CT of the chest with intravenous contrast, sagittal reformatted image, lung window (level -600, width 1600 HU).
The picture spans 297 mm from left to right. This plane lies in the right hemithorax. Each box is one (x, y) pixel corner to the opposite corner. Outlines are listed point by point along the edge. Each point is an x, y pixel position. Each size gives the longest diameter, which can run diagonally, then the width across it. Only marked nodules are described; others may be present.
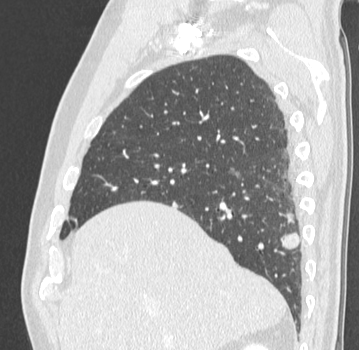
On this image: This plane shows at least three nodules. (1) 6 x 4 mm pulmonary nodule in the right lung, at (175, 204). (2) 11 x 8 mm cluster of touching nodules or irregular nodule in the right lower lobe, posteriorly, within (286, 212) to (295, 223). (3) Solid pulmonary nodule, 16 x 15 mm, in the right lower lobe, posteriorly, outline 286,233 285,239 283,242 283,246 286,248 296,248 300,241 297,233.
Summary: Multiple pulmonary nodules, up to 16 mm here.